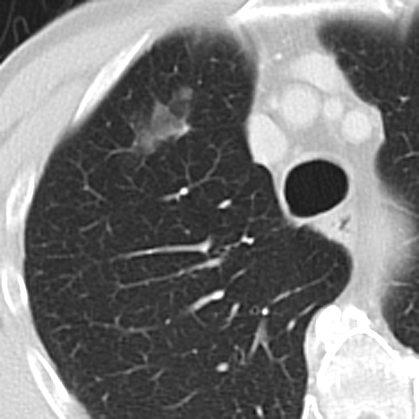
CT of the lungs, magnified axial image, lung window.
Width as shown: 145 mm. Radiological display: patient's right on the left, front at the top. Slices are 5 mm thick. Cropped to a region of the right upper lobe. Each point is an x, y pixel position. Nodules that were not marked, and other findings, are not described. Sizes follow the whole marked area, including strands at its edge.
FINDINGS: At least two nodules are seen on this slice. (1) Irregular nodule or cluster of touching nodules, 21 x 15 mm, in the right upper lobe, at (166, 126). (2) Pulmonary nodule, 7 x 5 mm, in the right upper lobe, at (185, 93).
Summary: Multiple pulmonary nodules, up to 21 mm here.